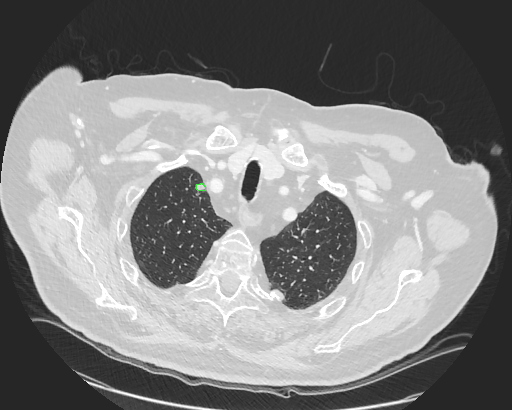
CT of the chest, contrast-enhanced, axial slice, lung window (level -500, width 1500 HU).
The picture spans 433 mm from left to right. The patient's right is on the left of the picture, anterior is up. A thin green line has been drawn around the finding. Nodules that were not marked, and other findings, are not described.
A solid lung nodule is seen in the apical zone of the right lung, anteriorly, abutting the mediastinal or hilar structures; it measures about 0.7 x 0.5 cm on this slice.